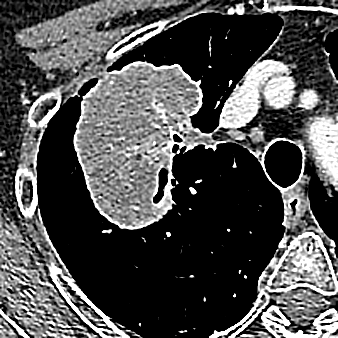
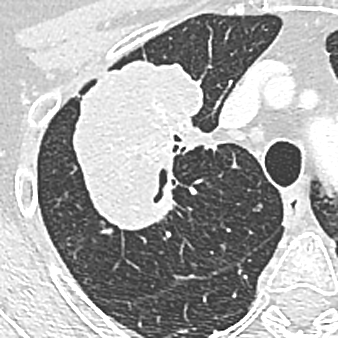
Chest CT, one lung mass in several planes.
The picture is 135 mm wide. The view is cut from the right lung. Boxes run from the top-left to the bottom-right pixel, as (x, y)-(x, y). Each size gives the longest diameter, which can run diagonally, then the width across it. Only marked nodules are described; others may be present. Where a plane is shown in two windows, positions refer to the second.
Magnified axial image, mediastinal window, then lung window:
A solid lung mass is seen in the right lung; it measures about 70 x 58 mm on this slice. It is dense throughout, with no ground-glass part. On the soft-tissue window it remains visible, about 60 HU. Location on the image: (73, 62)-(216, 231).
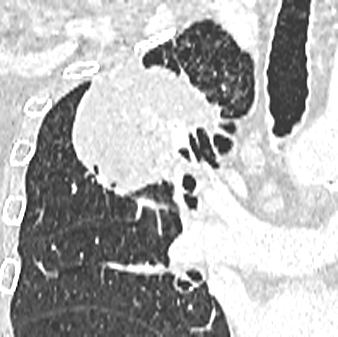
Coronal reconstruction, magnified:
Solid lung mass in the right lung, about 60 x 50 mm. Its bounding box is (73, 66)-(221, 189).
Impression: Solid lung mass in the right lung. It has a volume of about 88 mL and a craniocaudal extent of 54 mm.